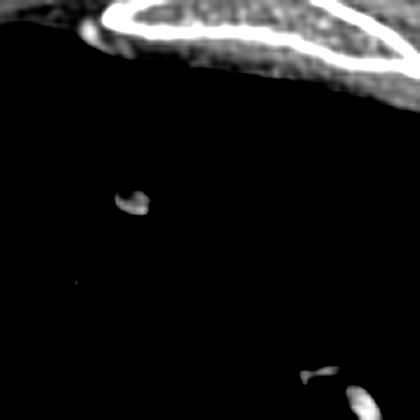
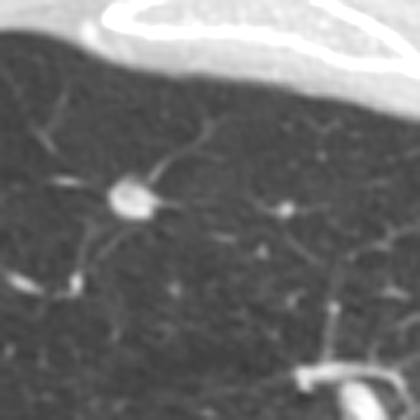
CT of the chest, targeted transverse slice, mediastinal window, then lung window.
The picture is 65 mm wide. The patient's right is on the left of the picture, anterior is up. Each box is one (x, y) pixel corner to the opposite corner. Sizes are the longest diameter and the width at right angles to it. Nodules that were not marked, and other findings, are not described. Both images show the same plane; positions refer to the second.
{"findings": "There is a nodule in the lung, surrounded by aerated lung, measuring about 0.8 x 0.7 cm.", "position": "(113, 179) to (159, 225).", "impression": "0.8 cm nodule in the lung."}